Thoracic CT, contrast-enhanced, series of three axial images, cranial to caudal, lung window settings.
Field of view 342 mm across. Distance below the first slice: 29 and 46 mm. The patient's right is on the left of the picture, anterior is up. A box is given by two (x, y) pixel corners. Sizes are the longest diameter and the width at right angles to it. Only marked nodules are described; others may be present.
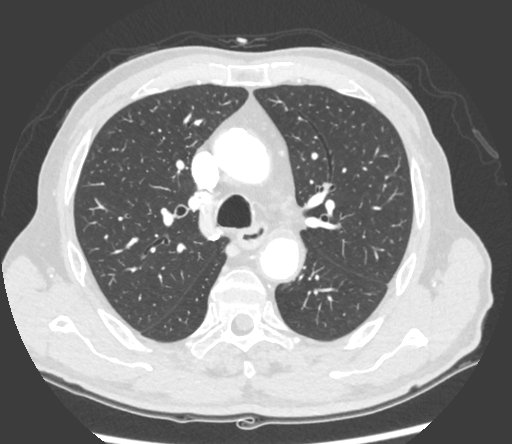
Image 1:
No nodule is marked on this slice.
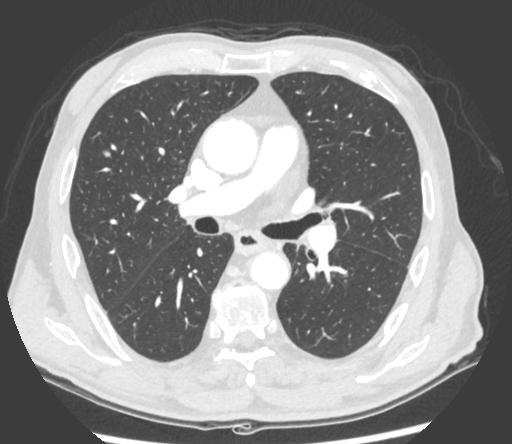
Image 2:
There is a solid nodule in the right mid zone, anterior, measuring about 0.6 x 0.6 cm. It is larger on the slices above. Position: (103, 150)-(111, 158).
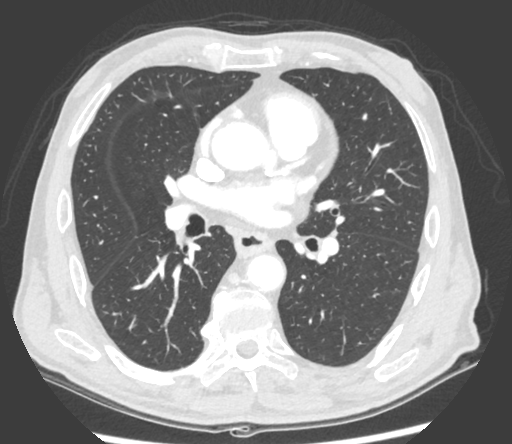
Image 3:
No marked nodule on this slice.
IMPRESSION: Nodule in the mid zone of the right lung, up to 0.6 cm on these images.